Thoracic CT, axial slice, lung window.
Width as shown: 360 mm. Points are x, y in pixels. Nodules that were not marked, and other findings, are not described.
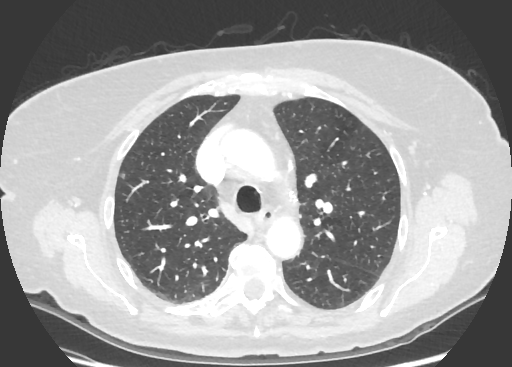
Description: Pulmonary nodule in the right upper lobe, peripheral, about 5 x 3 mm. Position: (123, 176).